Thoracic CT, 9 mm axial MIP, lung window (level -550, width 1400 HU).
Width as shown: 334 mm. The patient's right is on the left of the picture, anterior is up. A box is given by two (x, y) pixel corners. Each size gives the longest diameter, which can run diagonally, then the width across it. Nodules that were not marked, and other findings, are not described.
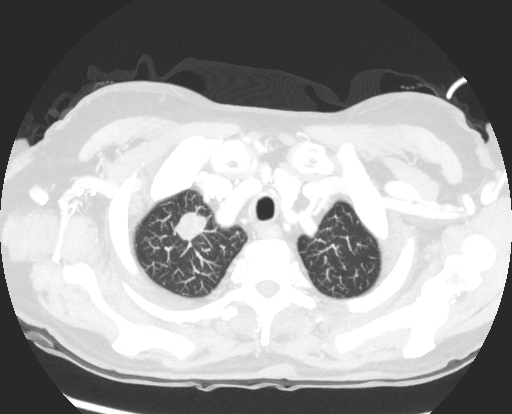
On this image: Solid nodule in the right lung, about 22 by 18 mm. Location on the image: (175, 212)-(206, 241).
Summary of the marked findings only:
22 mm solid nodule in the right lung.